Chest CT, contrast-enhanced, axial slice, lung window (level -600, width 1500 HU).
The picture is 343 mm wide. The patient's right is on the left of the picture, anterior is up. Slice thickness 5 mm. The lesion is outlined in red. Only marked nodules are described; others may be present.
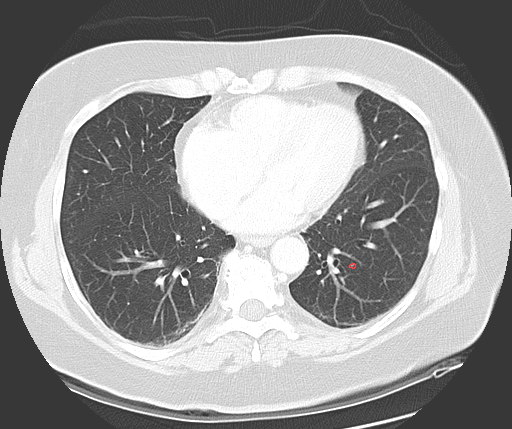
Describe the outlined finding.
This slice shows a pulmonary nodule of about 3 mm in the left lower zone, posterior, surrounded by aerated lung.